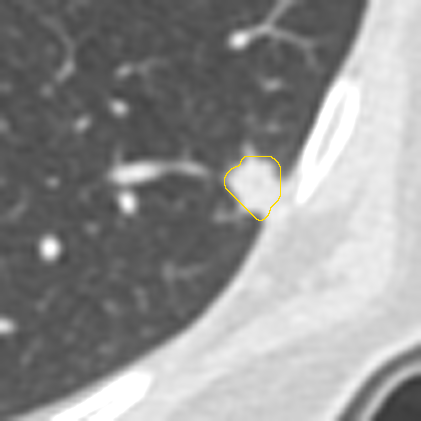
Chest CT, axial image, magnified, lung window (level -600, width 1600 HU).
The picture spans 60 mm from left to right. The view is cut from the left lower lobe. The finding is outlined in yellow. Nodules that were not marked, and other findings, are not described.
A solid pulmonary nodule is seen in the left lower lobe, in contact with the chest wall pleura; it measures about 0.9 x 0.8 cm on this slice. It is of uniform soft-tissue density and hides the vessels within it.